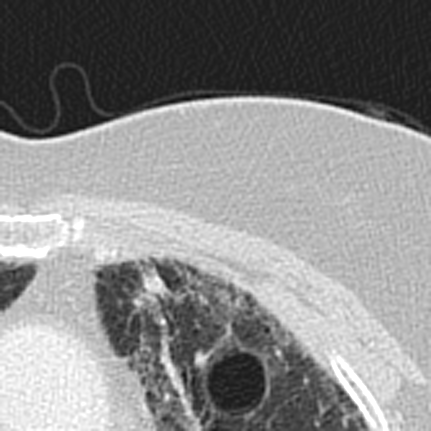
CT of the chest, four magnified axial slices from top to bottom, lung window.
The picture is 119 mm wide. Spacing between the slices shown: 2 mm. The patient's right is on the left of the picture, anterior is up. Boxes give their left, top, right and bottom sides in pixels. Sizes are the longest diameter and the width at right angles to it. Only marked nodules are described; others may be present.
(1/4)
A solid nodule is seen in the lung; it measures about 1.1 x 0.9 cm on this slice. This slice passes near its upper edge. Position: left=135, top=275, right=170, bottom=311.
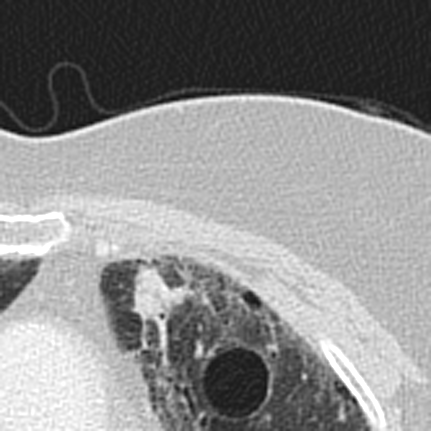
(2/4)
It measures about 1.7 x 1.6 cm on this slice. Position: left=135, top=265, right=189, bottom=324.
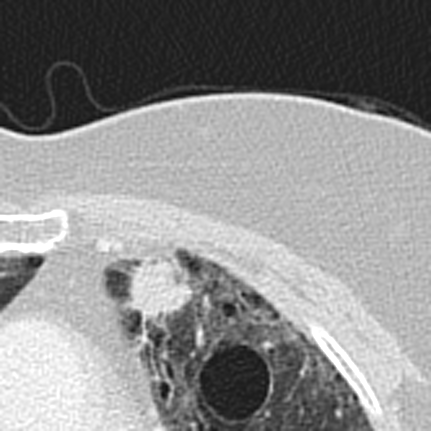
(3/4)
The nodule measures about 2.0 x 1.8 cm here. It is of uniform soft-tissue density and hides the vessels within it. It lies within left=127, top=254, right=191, bottom=318.
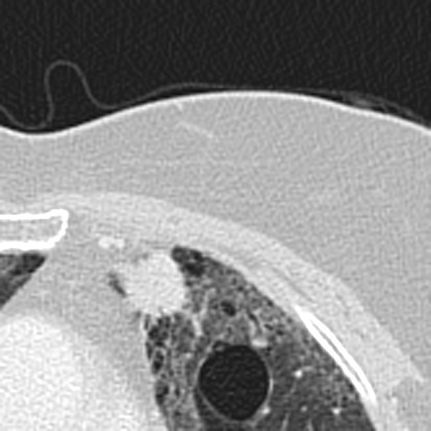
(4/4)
The nodule measures about 2.2 x 1.9 cm here. Location on the image: left=117, top=252, right=189, bottom=318.
Impression: Solid nodule in the lung, up to 2.2 cm on these images.